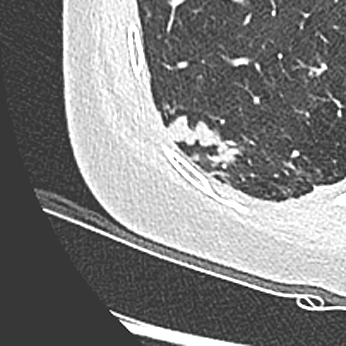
Chest CT, targeted transverse slice, lung window.
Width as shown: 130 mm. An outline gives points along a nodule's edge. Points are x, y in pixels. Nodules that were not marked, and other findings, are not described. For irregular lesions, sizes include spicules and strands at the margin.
On this image: Cluster of touching nodules or irregular nodule in the lung, against the costal pleura, about 29 x 13 mm. Its edge follows 166,129 175,143 193,145 198,140 202,146 215,146 217,155 211,160 217,163 230,163 237,156 205,123 192,128 184,116.